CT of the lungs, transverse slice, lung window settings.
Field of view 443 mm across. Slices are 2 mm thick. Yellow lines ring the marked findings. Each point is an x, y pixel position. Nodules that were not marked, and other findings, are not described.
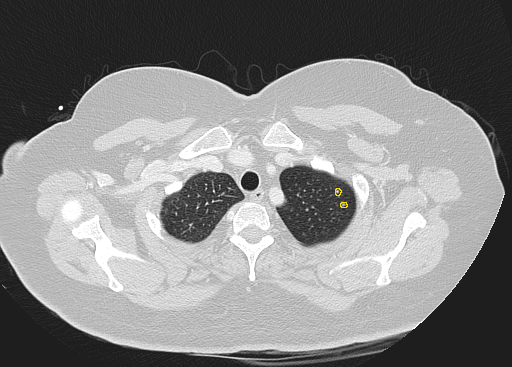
FINDINGS: There are two pulmonary nodules on this slice. (1) Nodule, 5 mm, in the left upper zone, close to the pleura, at (338, 191). (2) Nodule, 5 mm, in the upper zone of the left lung, close to the pleura, at (343, 204).
Impression: Multiple pulmonary nodules in the left lung, up to 5 mm here.